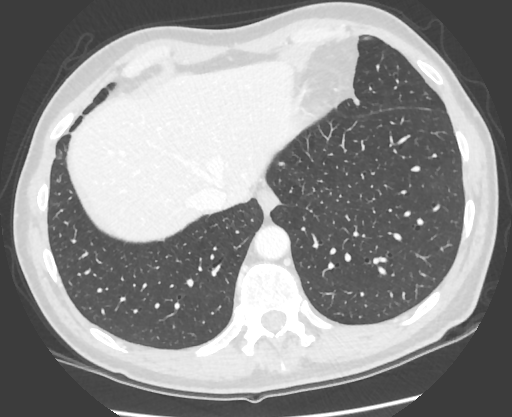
CT of the lungs, series of seven axial images, cranial to caudal, lung window (level -600, width 1600 HU).
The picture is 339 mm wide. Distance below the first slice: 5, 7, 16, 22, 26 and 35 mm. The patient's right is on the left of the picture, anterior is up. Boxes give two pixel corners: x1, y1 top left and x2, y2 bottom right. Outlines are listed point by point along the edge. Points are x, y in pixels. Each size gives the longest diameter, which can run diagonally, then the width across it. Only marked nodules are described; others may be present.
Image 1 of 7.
Nodule in the lower zone of the left lung, about 4 x 2 mm. It is larger on the slices above. It lies at (279, 163).
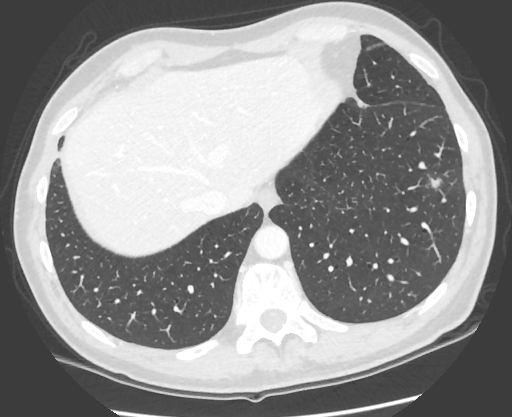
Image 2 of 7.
A solid nodule is seen in the left lower zone; it measures about 8 x 6 mm on this slice. It is larger on the slices below. It lies within x1=432 y1=178 x2=440 y2=187.
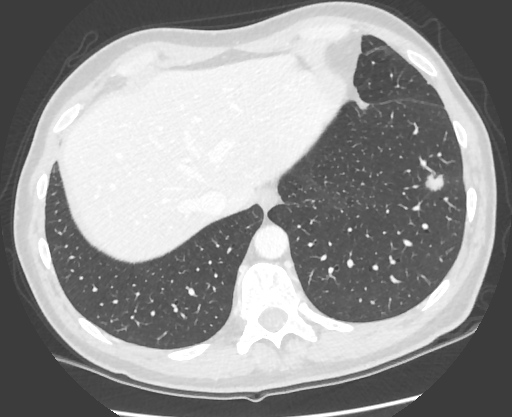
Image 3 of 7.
There is a solid nodule in the lower zone of the left lung, measuring about 13 x 12 mm. Its edge follows 430,174 427,181 429,189 431,191 441,190 441,175 436,178.
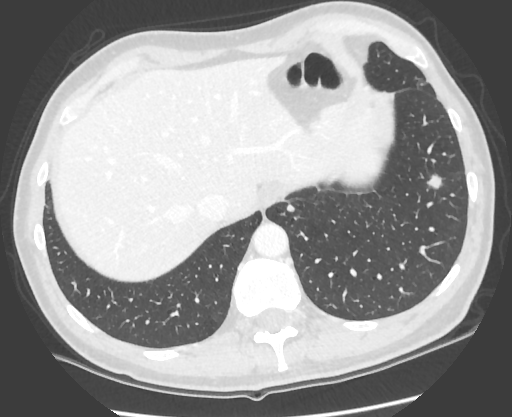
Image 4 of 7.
This slice shows two pulmonary nodules. (1) Nodule, 5 mm, in the lower zone of the left lung, at (290, 208). (2) Solid nodule, 8 mm, in the left lower lung, within x1=431 y1=176 x2=441 y2=187.
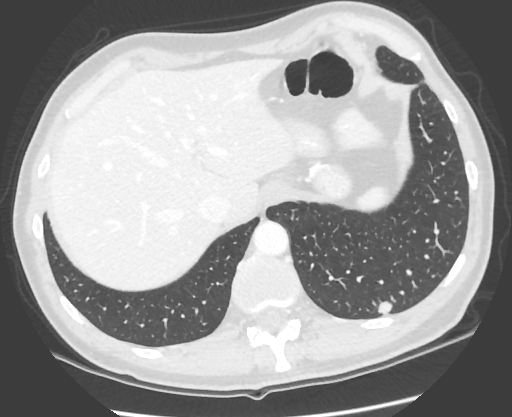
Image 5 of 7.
Nodule in the left lower zone, posterior, about 10 x 8 mm. Location on the image: x1=379 y1=303 x2=391 y2=314.
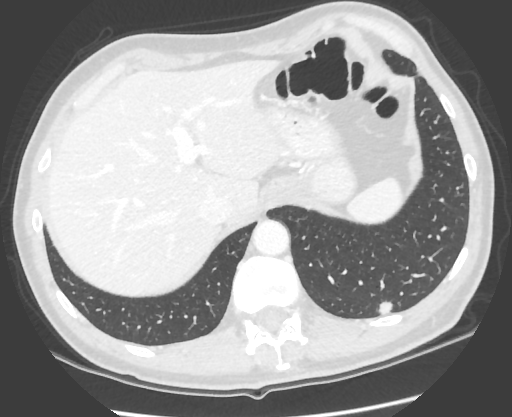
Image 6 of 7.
There is a rounded nodule in the left lower lung, posteriorly, abutting the pleura, measuring about 10 x 8 mm. Position: x1=380 y1=303 x2=391 y2=315.
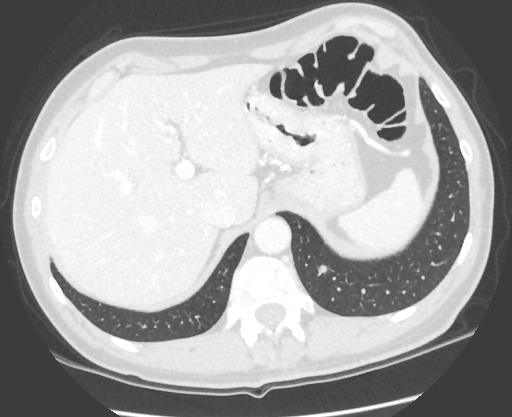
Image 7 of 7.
This slice shows a nodule of about 6 mm in the left lower lung, posteriorly, surrounded by aerated lung. Its bounding box is x1=321 y1=266 x2=327 y2=273.
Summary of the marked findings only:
Multiple pulmonary nodules in the left lung.